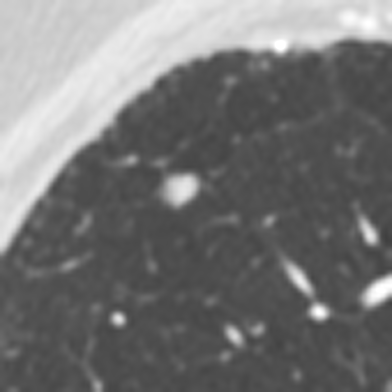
CT of the chest, targeted axial image, lung window.
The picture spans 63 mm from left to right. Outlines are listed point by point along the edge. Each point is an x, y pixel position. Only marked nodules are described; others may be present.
{"findings": "This slice shows a nodule of about 7 mm in the lung. This slice passes near its upper edge.", "position": "196,176 179,175 162,186 162,200 171,210 181,211 197,200 202,183."}